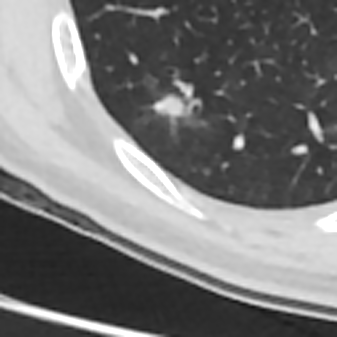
Thoracic CT, axial image, magnified, lung window.
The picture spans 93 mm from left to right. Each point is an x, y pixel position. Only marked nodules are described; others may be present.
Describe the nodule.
There is a solid nodule in the lung, measuring about 0.8 x 0.6 cm.
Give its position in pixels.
It lies at (174, 107).